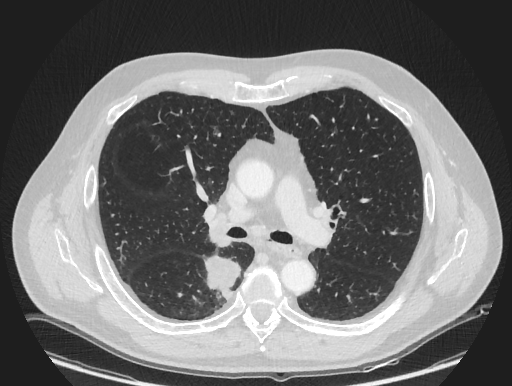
Chest CT, contrast-enhanced, axial slice, lung window.
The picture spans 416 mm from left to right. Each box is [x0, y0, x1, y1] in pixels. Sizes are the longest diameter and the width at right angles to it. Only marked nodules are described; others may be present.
{"findings": "A solid mass is seen in the right mid zone, posterior; it measures about 39 by 31 mm on this slice.", "position": "[205, 255, 241, 300]."}